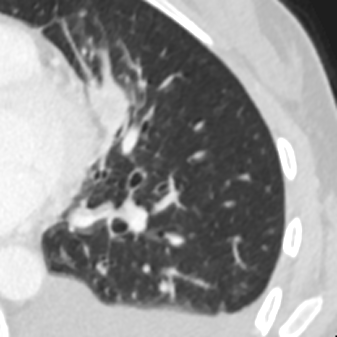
CT of the lungs, enlarged axial slice, lung window.
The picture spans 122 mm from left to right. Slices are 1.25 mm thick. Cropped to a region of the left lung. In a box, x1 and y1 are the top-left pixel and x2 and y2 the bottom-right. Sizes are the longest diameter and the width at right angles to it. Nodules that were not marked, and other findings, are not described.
On this image: Solid mass in the left lung, about 31 x 14 mm. It lies within x1=89 y1=50 x2=127 y2=136.